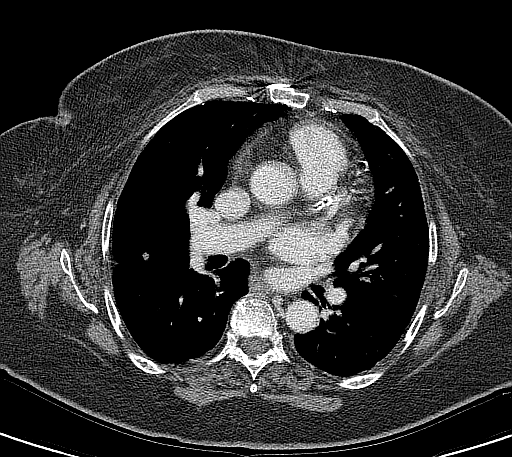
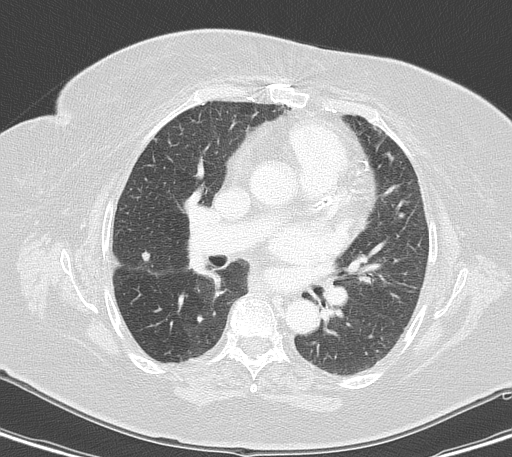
CT of the chest, axial image, mediastinal window, then lung window.
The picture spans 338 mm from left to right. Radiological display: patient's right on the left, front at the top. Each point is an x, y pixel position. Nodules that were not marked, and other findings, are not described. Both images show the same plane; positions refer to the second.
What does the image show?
A solid lung nodule is seen in the right mid zone, away from the chest wall; it measures about 7 mm on this slice.
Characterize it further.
It is of uniform soft-tissue density and hides the vessels within it.
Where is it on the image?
Position: (146, 256).